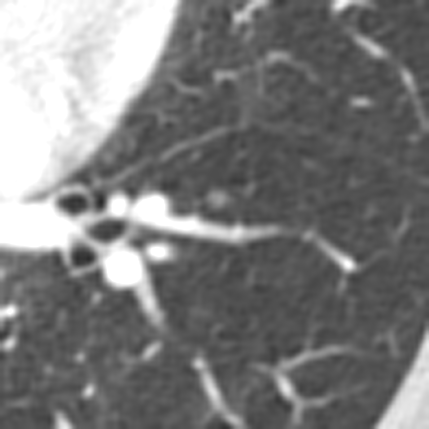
Chest CT, series of three magnified axial images, cranial to caudal, lung window settings.
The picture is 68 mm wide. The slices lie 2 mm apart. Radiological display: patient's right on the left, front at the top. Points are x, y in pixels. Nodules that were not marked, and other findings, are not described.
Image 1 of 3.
A nodule is seen in the lung; it measures about 0.4 x 0.3 cm on this slice. Location on the image: (216, 201).
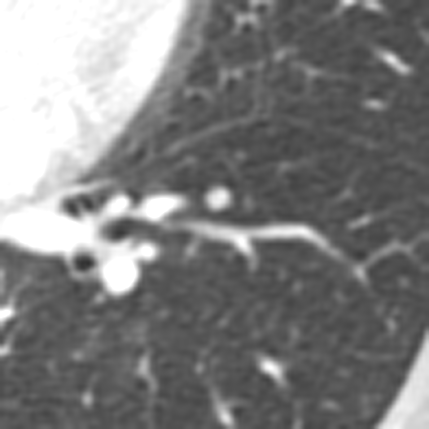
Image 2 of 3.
This slice shows a nodule of about 0.4 x 0.4 cm in the lung, away from the chest wall. Position: (217, 199).
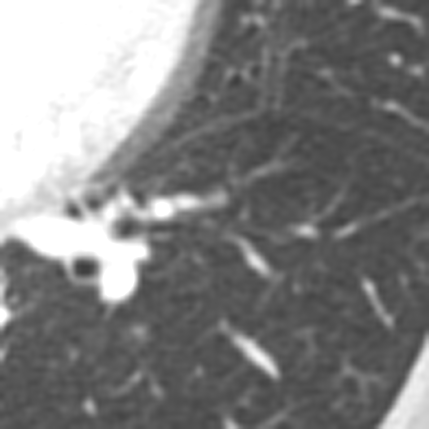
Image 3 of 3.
This slice shows a nodule of about 0.4 x 0.3 cm in the lung. Position: (223, 200).
Conclusion: Nodule in the lung, up to 0.4 cm on these images.